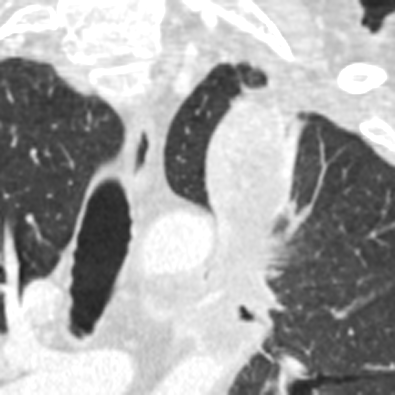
Thoracic CT, targeted coronal reconstruction, lung window (level -500, width 1500 HU).
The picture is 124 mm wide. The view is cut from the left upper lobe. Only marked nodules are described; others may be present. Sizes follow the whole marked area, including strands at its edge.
Findings: A solid mass is seen in the left upper lobe; it measures about 8.2 x 4.0 cm on this plane.
IMPRESSION: 8.2 cm solid mass in the left upper lobe.